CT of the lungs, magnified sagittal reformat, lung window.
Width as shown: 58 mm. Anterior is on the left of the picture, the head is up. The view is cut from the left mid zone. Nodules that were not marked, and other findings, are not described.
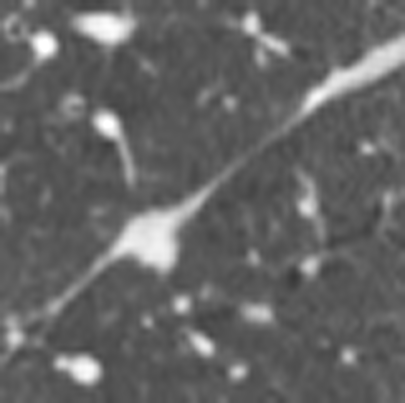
This plane shows a solid pulmonary nodule of about 1.0 x 1.0 cm in the left mid zone. It is of uniform soft-tissue density and hides the vessels within it.